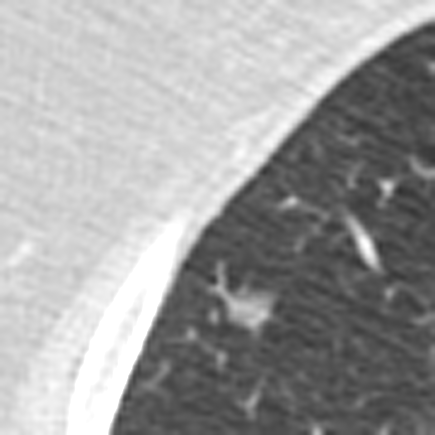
CT of the chest, series of six magnified axial images, cranial to caudal, lung window.
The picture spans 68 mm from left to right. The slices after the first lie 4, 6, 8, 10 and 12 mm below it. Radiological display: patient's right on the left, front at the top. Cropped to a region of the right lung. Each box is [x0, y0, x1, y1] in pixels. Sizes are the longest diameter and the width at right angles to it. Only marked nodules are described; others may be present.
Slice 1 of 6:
There is a solid lung nodule in the right lung, measuring about 8 x 6 mm. Location on the image: [227, 295, 274, 328].
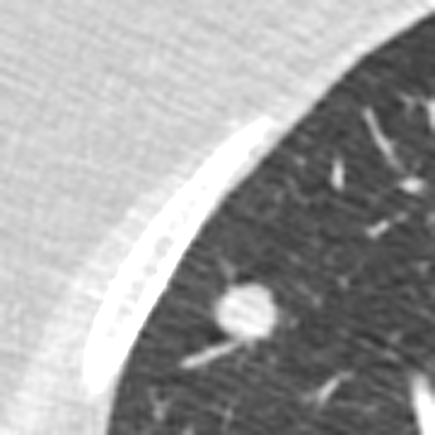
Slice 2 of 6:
This slice shows a solid lung nodule of about 10 x 9 mm in the right lung, peripheral. It is dense throughout, with no ground-glass part. Location on the image: [222, 285, 279, 342].
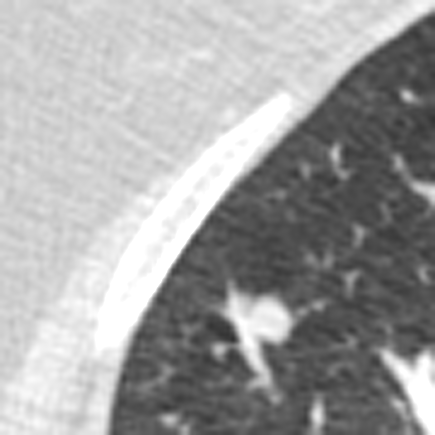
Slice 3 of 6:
There is a solid lung nodule in the right lung, measuring about 10 x 8 mm. Location on the image: [242, 292, 294, 347].
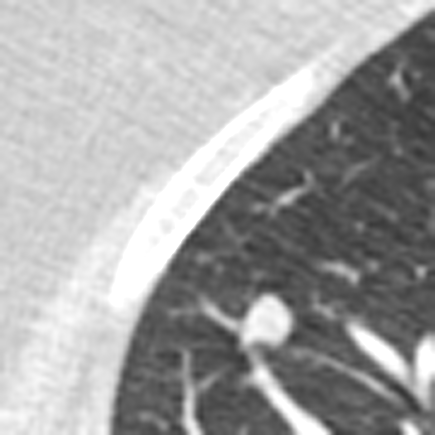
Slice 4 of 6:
This slice shows a solid lung nodule of about 10 x 8 mm in the right lung, subpleural. Its bounding box is [242, 295, 294, 350].
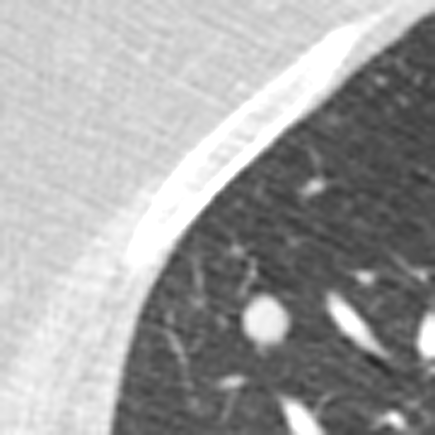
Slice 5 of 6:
There is a solid lung nodule in the right lung, measuring about 6 mm. Location on the image: [247, 300, 287, 337].
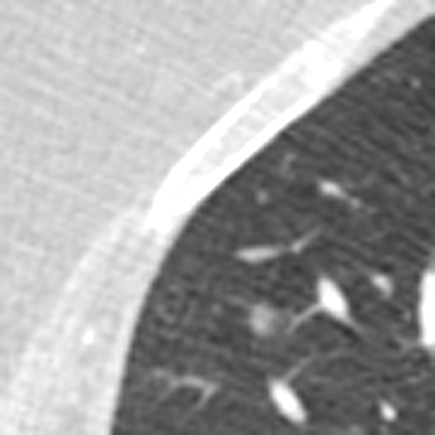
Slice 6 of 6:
A solid lung nodule is seen in the right lung; it measures about 6 x 4 mm on this slice. Its bounding box is [251, 305, 279, 340].
IMPRESSION: Solid lung nodule in the right lung, up to 10 mm on these images.